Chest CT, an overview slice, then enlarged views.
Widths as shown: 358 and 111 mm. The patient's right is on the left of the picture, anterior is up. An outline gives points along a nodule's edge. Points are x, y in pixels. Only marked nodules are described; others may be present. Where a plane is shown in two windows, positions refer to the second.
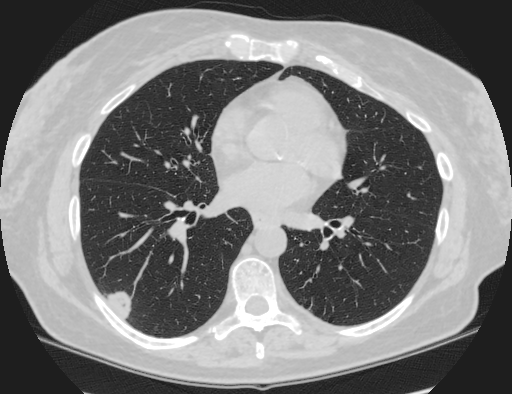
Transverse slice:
Solid nodule in the right lung, posteriorly, against the costal pleura, about 2.3 x 1.6 cm. Outline: 106,295 107,302 117,313 125,318 128,318 130,316 133,304 130,296 126,292 120,291.
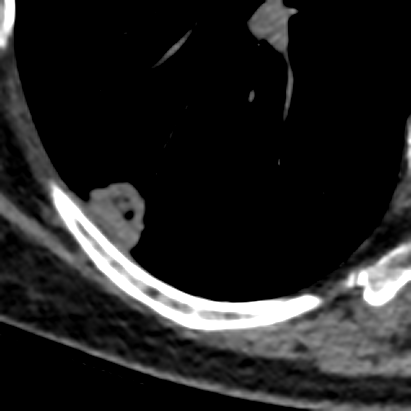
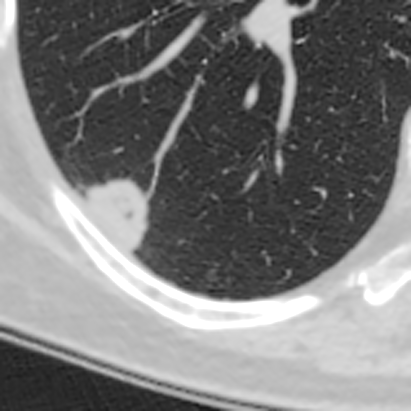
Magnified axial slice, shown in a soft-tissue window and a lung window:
There is a solid nodule in the lung, in contact with the chest wall pleura, measuring about 2.3 x 1.6 cm. Its edge follows 84,189 85,207 111,236 134,250 146,244 154,213 146,192 135,181 121,178.
IMPRESSION: Solid nodule in the right lung, up to 2.3 cm on these images.